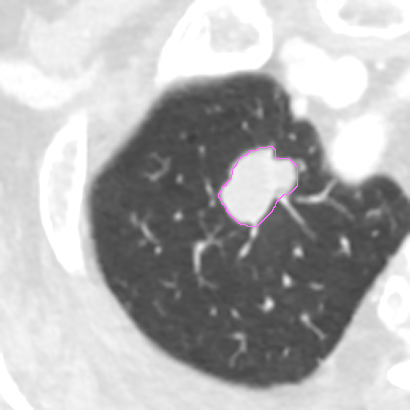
Chest CT, magnified axial slice, lung window (level -550, width 1400 HU).
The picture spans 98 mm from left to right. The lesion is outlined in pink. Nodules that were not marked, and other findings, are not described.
On this image: Solid nodule in the lung, about 20 x 17 mm. It is of uniform soft-tissue density and hides the vessels within it.